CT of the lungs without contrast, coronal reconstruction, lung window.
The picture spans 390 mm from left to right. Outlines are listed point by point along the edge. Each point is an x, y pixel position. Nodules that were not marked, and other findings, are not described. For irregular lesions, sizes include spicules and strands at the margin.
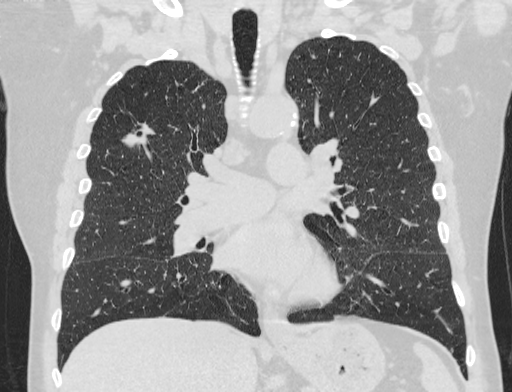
On this image: There is an irregularly shaped solid pulmonary nodule in the right upper lobe, measuring about 2.3 x 1.6 cm. Its edge follows 146,123 143,123 143,129 140,130 143,133 142,136 128,134 126,138 123,138 128,147 148,140 151,131.